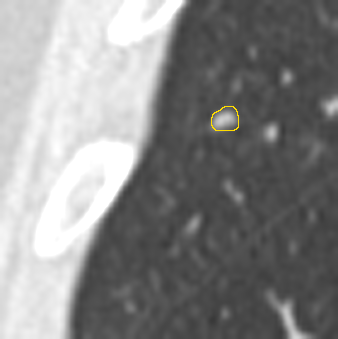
Thoracic CT, sagittal reconstruction, magnified, lung window settings.
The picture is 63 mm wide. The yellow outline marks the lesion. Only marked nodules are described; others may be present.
Description: A nodule is seen in the lung; it measures about 5 mm on this plane.